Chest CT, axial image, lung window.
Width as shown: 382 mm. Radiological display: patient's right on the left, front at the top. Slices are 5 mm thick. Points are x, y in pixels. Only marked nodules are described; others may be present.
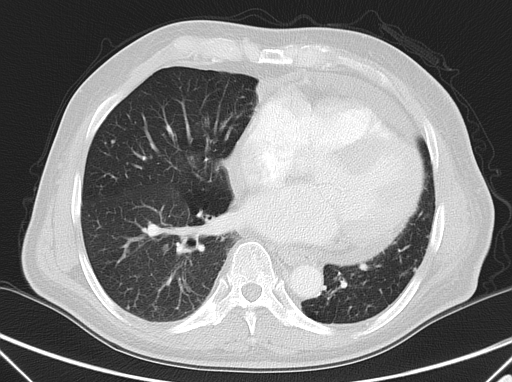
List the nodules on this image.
Three nodules are seen on this slice. (1) 4 mm pulmonary nodule in the right lung, anterior, at (113, 140). (2) Pulmonary nodule, 4 mm, in the right lung, posteriorly, in contact with the chest wall pleura, at (128, 306). (3) 3 mm pulmonary nodule in the lower zone of the left lung, against the costal pleura, at (415, 269).